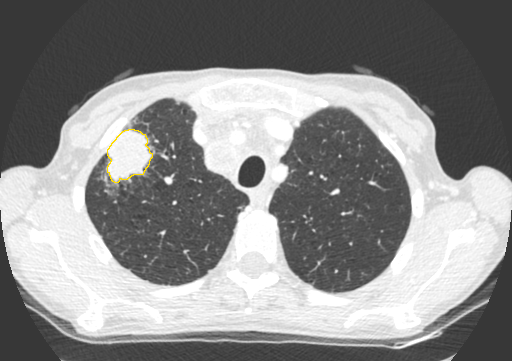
CT of the chest with intravenous contrast, axial image at the level of the upper lung zones, lung window (level -600, width 1500 HU).
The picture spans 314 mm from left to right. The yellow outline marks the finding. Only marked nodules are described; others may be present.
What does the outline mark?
A solid lung mass is seen in the right upper lobe; it measures about 34 by 26 mm on this slice.